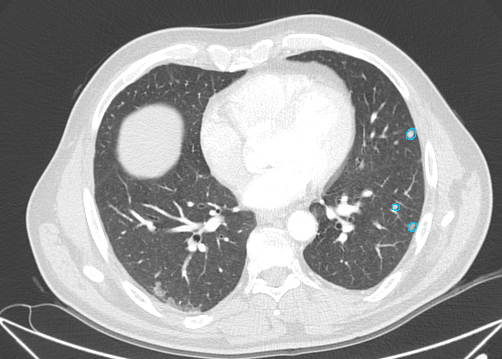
Chest CT, contrast-enhanced, transverse slice, lung window settings.
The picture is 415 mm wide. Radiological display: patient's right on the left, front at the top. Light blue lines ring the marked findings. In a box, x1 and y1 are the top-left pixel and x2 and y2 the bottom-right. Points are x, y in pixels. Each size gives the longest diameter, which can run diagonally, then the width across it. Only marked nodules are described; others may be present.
This slice shows three pulmonary nodules. (1) 0.5 x 0.4 cm nodule in the left lower lung, at (395, 207). (2) Nodule, 0.9 x 0.6 cm, in the left lower lung, within x1=407 y1=129 x2=414 y2=138. (3) 0.7 x 0.5 cm nodule in the left lower lung, posteriorly, within x1=409 y1=223 x2=415 y2=230.